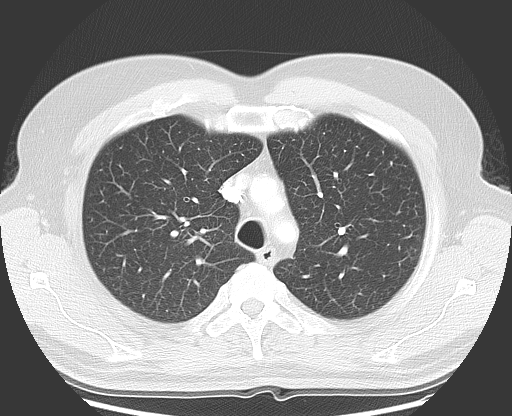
CT of the chest, contrast-enhanced, seven axial slices from top to bottom, lung window.
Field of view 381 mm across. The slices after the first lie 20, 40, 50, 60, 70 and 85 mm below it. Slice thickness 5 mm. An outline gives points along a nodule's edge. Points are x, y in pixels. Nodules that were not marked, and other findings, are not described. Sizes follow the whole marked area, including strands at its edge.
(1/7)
No nodule is marked on this slice.
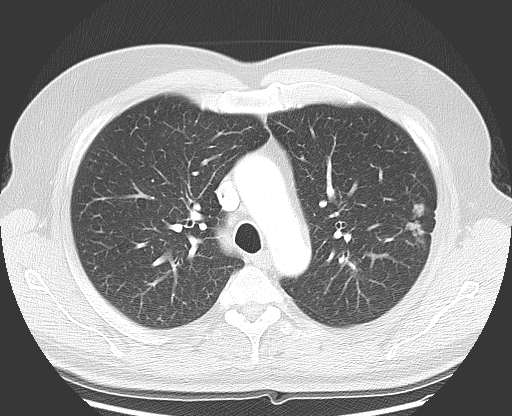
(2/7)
There is a solid mass in the left lung, measuring about 2.8 x 1.6 cm. Outline: 418,202 415,202 412,205 411,213 414,216 414,219 403,225 408,238 414,238 423,234 422,216 426,209 424,205.
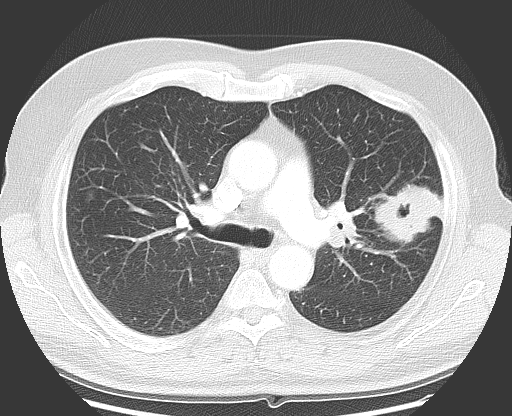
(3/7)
The mass measures about 5.3 x 3.8 cm here. Its edge follows 429,190 406,191 390,202 371,207 372,222 377,228 393,236 401,245 406,245 418,230 426,228 428,219 438,210 438,198.
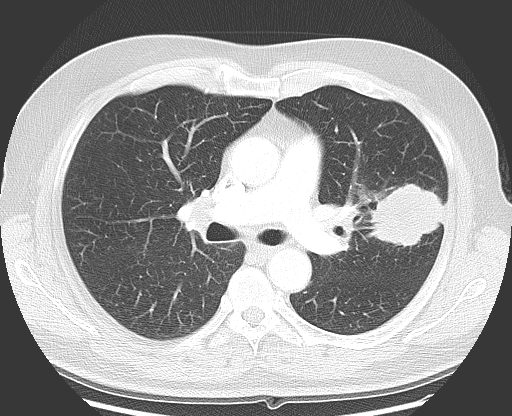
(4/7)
It measures about 5.7 x 4.3 cm on this slice. This is its widest level. Its edge follows 441,202 424,189 412,185 392,195 384,196 375,202 371,211 371,220 375,229 373,235 384,242 415,245 420,235 428,235 442,225.
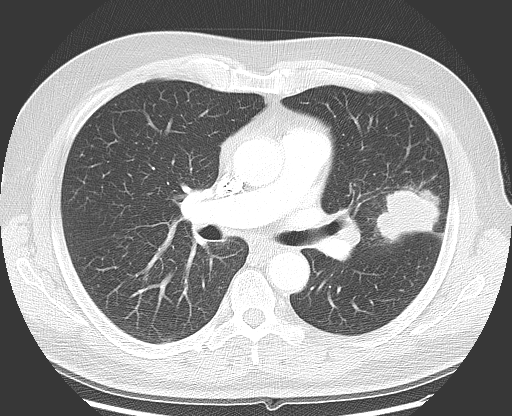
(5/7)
At this level it is about 5.2 x 4.0 cm. Its edge follows 388,194 386,209 378,215 380,234 388,238 399,238 403,233 432,230 441,206 438,197 428,191 424,191 423,194 408,191.
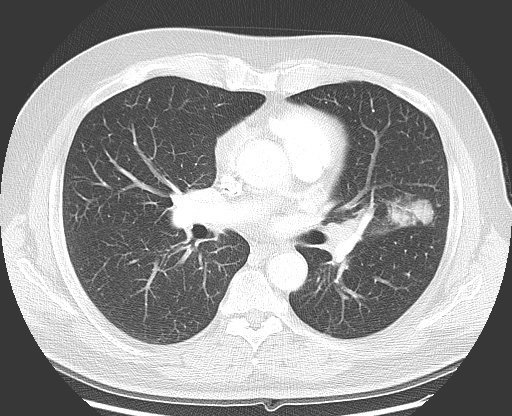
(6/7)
At this level it is about 3.6 x 2.2 cm. Its edge follows 435,212 425,198 420,198 416,202 401,204 389,209 387,215 391,219 399,221 402,224 407,225 409,222 410,224 417,225 419,221 433,222.
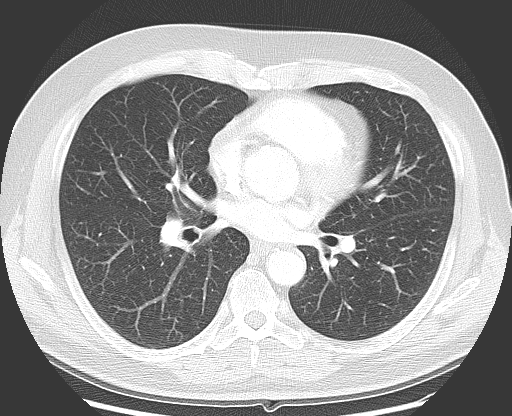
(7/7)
No nodule is marked on this slice.
Conclusion: Solid mass in the left lung, up to 5.7 cm on these images.